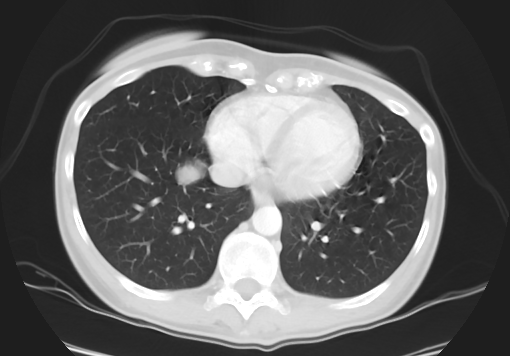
CT of the chest with intravenous contrast, axial slice, lung window.
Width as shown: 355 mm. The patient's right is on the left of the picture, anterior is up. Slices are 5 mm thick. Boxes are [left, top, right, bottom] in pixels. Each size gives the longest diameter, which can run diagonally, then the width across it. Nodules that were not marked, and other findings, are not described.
Description: A solid nodule is seen in the right lower zone; it measures about 23 x 15 mm on this slice. Its bounding box is [174, 163, 204, 185].